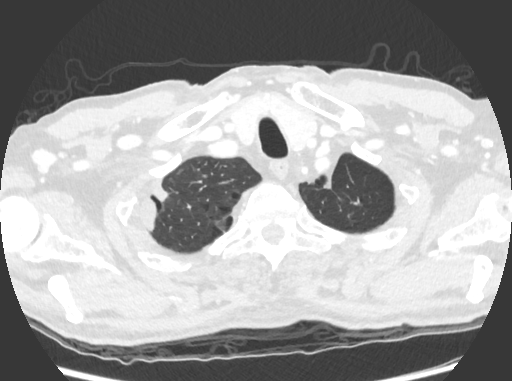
CT of the lungs, contrast-enhanced, series of six axial images, cranial to caudal, lung window (level -600, width 1500 HU).
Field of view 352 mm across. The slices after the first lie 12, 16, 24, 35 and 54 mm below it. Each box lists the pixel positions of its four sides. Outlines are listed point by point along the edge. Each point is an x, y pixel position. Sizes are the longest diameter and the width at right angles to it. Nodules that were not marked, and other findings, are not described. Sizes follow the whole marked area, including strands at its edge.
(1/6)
Solid mass in the right upper lobe, about 36 by 16 mm. Its outline runs through (160, 180) (146, 196) (141, 206) (141, 219) (144, 225) (149, 230) (152, 230) (156, 214) (155, 206) (150, 200) (149, 195) (153, 194) (162, 200) (167, 197) (167, 193) (161, 187).
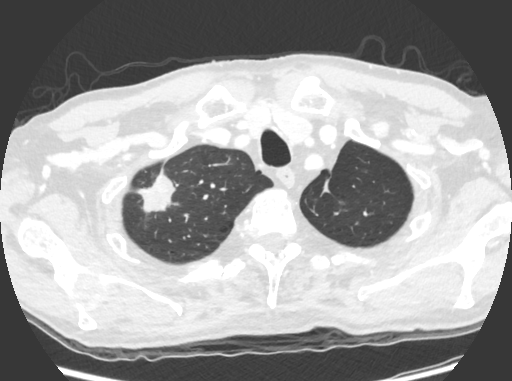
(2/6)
Solid mass in the right upper lobe, in contact with the chest wall pleura, about 29 by 23 mm. It is of uniform soft-tissue density and hides the vessels within it. It lies within left=138, top=172, right=174, bottom=211.
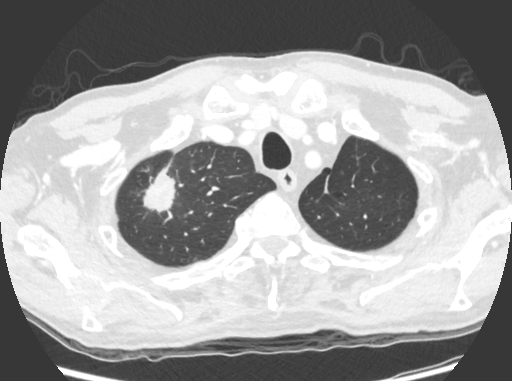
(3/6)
Solid mass in the right upper lobe, against the costal pleura, about 30 by 20 mm. It lies within left=144, top=168, right=174, bottom=211.
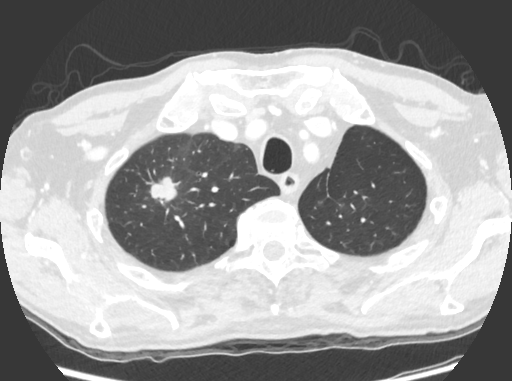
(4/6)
Solid mass in the right upper lobe, about 17 by 14 mm. It is larger on the slices above. Its bounding box is left=152, top=178, right=175, bottom=199.
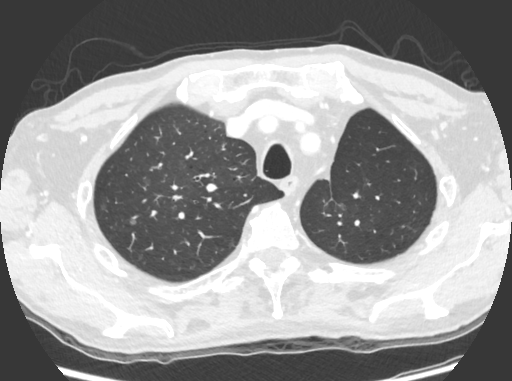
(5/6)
A nodule is seen in the right upper lobe, away from the chest wall; it measures about 5 mm on this slice. Position: left=130, top=220, right=136, bottom=225.
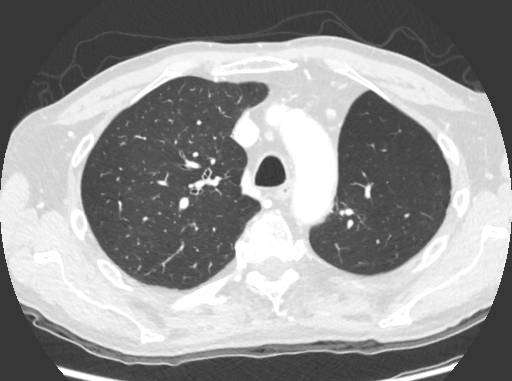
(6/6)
No marked nodule on this slice.
Conclusion: These slices show two lesions in the right lung.